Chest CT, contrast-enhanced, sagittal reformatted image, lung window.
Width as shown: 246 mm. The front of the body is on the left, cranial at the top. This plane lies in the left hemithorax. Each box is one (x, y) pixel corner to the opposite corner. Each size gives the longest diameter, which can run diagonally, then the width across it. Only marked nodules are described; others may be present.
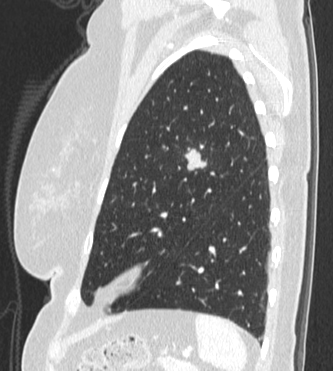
Description: There is a solid nodule in the mid zone of the left lung, measuring about 18 by 15 mm. It is dense throughout, with no ground-glass part. It lies within (186, 150) to (207, 168).
IMPRESSION: Solid nodule in the left mid zone, 18 mm.